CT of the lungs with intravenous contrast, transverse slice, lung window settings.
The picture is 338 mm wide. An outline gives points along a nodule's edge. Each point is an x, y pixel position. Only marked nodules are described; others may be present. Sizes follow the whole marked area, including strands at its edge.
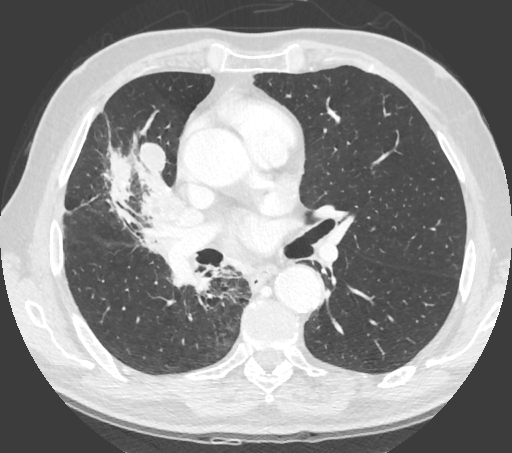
On this image: Two lesions are seen on this slice. (1) 4.0 x 1.8 cm solid mass in the mid zone of the right lung, outline (111, 150) (113, 167) (109, 176) (112, 181) (114, 204) (114, 201) (119, 199) (129, 208) (123, 199) (130, 195) (124, 188) (129, 185) (127, 179) (130, 164) (125, 157) (118, 156). (2) Solid mass, 5.4 x 2.8 cm, in the mid zone of the right lung, outline (146, 143) (140, 154) (150, 175) (134, 156) (141, 185) (150, 189) (149, 196) (144, 194) (142, 209) (152, 218) (147, 221) (166, 221) (184, 205) (159, 175) (160, 147).
Impression: Two pulmonary lesions in the right lung, the largest 5.4 cm on this slice.